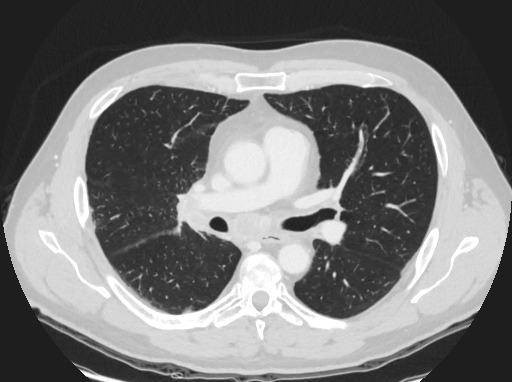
CT of the chest, axial image, lung window.
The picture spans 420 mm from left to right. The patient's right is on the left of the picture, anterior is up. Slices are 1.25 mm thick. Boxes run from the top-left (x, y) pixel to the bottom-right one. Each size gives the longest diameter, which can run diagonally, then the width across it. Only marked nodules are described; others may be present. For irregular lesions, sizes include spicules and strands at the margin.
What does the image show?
Solid mass in the right lung, about 36 x 25 mm.
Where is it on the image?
Position: (177, 190) to (209, 231).